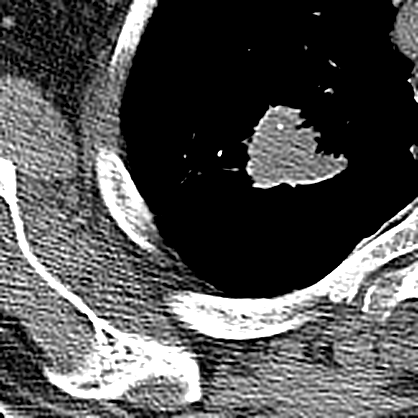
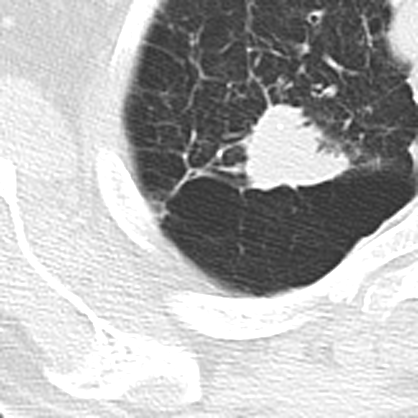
Chest CT, magnified axial image, mediastinal window, then lung window.
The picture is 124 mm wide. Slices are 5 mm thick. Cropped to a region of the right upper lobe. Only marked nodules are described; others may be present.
A solid mass is seen in the right upper lobe, away from the chest wall; it measures about 37 x 27 mm on this slice. It is dense throughout, with no ground-glass part. On the soft-tissue window it remains visible, about 40 HU.